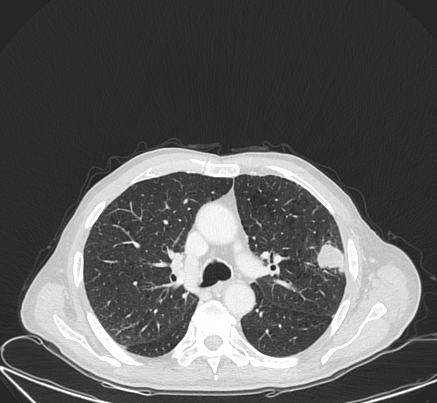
Chest CT with intravenous contrast, axial image, lung window (level -500, width 1500 HU).
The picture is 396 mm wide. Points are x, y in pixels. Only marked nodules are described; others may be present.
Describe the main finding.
There is a solid mass in the left upper lung, measuring about 26 by 23 mm.
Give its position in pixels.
Location on the image: (329, 256).